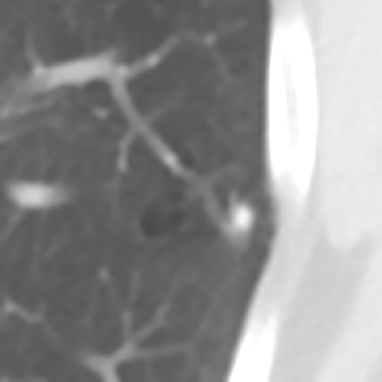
CT of the chest, enlarged axial slice, lung window.
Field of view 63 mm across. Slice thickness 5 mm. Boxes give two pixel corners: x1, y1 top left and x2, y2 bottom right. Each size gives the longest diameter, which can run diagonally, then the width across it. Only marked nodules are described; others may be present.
FINDINGS: Solid nodule in the lung, abutting the pleura, about 6 by 4 mm. Position: x1=229 y1=204 x2=254 y2=239.